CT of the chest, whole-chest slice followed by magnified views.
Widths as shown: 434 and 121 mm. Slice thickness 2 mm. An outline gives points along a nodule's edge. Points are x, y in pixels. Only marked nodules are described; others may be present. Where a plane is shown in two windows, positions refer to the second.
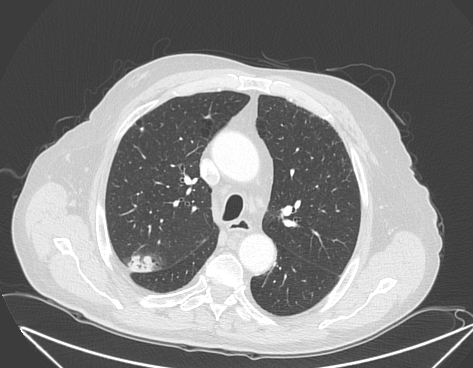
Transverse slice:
This slice shows a pulmonary nodule of about 27 x 18 mm in the upper zone of the right lung, posteriorly. Its outline runs through (128, 263) (130, 268) (135, 272) (154, 272) (157, 268) (156, 264) (149, 255) (143, 257) (140, 257) (138, 255) (132, 256).
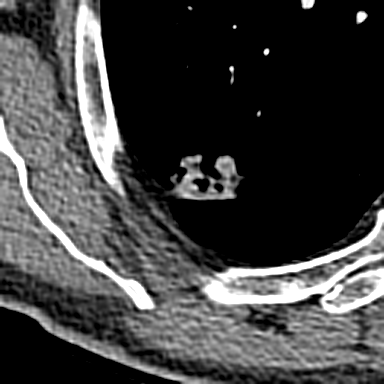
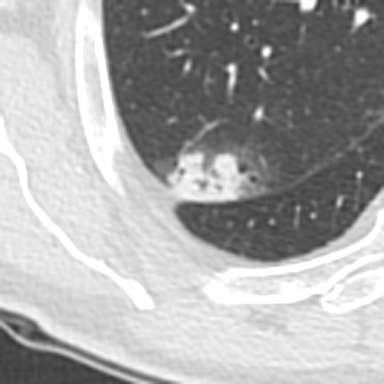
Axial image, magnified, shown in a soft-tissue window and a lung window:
A pulmonary nodule is seen in the right upper lung; it measures about 27 x 18 mm on this slice. Its outline runs through (169, 175) (169, 181) (177, 193) (192, 203) (244, 203) (254, 191) (251, 177) (230, 151) (213, 157) (205, 157) (198, 151) (182, 154).
IMPRESSION: Pulmonary nodule in the right upper lung, up to 27 mm on these images.